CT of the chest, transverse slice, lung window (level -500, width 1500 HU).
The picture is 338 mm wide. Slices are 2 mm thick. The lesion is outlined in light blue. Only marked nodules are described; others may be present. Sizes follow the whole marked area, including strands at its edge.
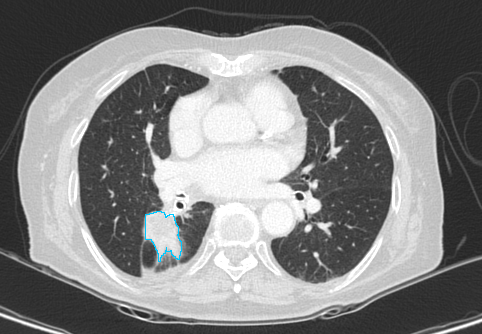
FINDINGS: Lobulated or irregular solid mass in the right lung, posterior, about 38 x 26 mm. It is dense throughout, with no ground-glass part.
Summary: Right lung: solid mass, 38 mm.